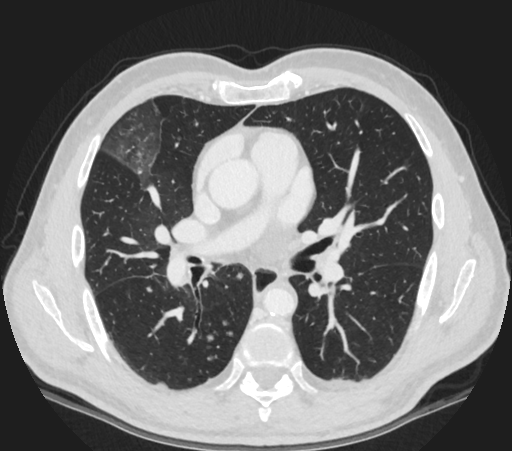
Chest CT, contrast-enhanced, an overview slice, then enlarged views.
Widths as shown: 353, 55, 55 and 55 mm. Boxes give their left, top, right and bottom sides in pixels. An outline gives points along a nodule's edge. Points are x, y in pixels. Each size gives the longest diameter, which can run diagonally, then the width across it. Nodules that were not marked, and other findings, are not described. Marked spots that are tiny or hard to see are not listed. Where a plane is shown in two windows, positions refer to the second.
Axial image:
There are four pulmonary nodules on this slice. (1) 6 mm nodule in the mid zone of the right lung, posteriorly, surrounded by aerated lung, within left=206, top=334, right=213, bottom=342. (2) 4 mm nodule in the right mid lung, posteriorly, away from the chest wall, at (225, 324). (3) 5 mm nodule in the right mid lung, posterior, at (230, 335). (4) 6 mm nodule in the right mid zone, within left=236, top=272, right=243, bottom=280.
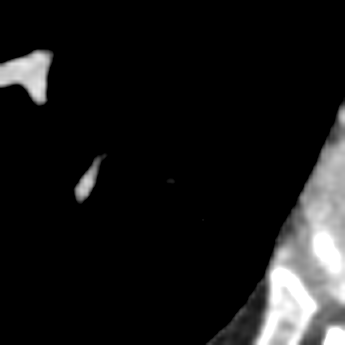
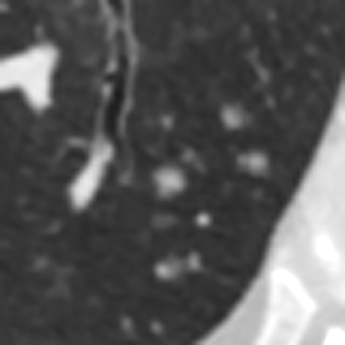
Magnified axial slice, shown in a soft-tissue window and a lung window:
There are three pulmonary nodules on this slice. (1) 6 mm nodule, away from the chest wall, outline (159, 166) (151, 175) (152, 201) (183, 201) (184, 174). (2) Nodule, 4 mm, away from the chest wall, outline (244, 110) (225, 114) (226, 132) (244, 135). (3) 5 mm nodule, within left=242, top=160, right=266, bottom=184.
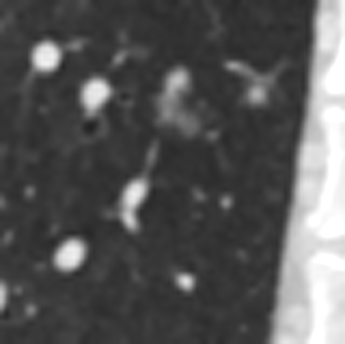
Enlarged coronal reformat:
Two nodules are seen on this plane. (1) Nodule, 8 by 4 mm, outline (182, 69) (170, 70) (160, 108) (168, 118) (178, 116) (177, 98) (188, 89). (2) Nodule, 4 by 2 mm, within left=243, top=94, right=265, bottom=105.
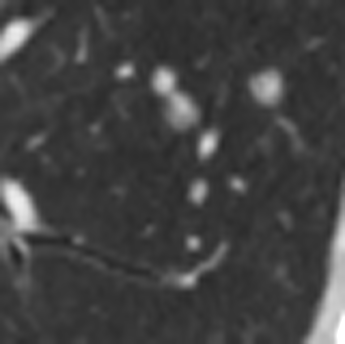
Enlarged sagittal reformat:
This plane shows a nodule of about 9 by 5 mm in the lung. Outline: (158, 69) (152, 83) (164, 97) (166, 116) (191, 117) (197, 102) (183, 95) (169, 69).
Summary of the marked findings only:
These slices show multiple nodules in the right lung.